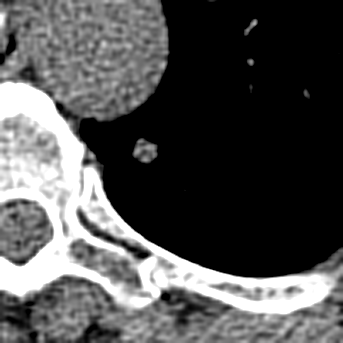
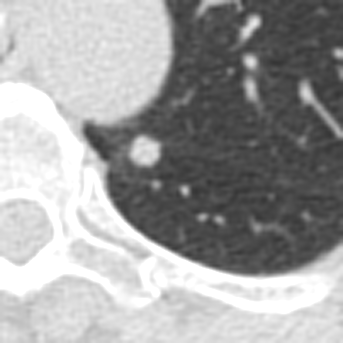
Thoracic CT, magnified axial image, shown in a soft-tissue window and a lung window.
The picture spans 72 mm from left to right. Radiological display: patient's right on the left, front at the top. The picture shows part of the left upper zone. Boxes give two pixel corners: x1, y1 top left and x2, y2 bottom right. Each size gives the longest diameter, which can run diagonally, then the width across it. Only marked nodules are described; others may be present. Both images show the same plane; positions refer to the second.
On this image: There is a solid nodule in the left upper zone, measuring about 6 mm. It is dense throughout, with no ground-glass part. Location on the image: x1=132 y1=137 x2=162 y2=169.
IMPRESSION: Solid nodule in the left upper lung, mean diameter 6 mm.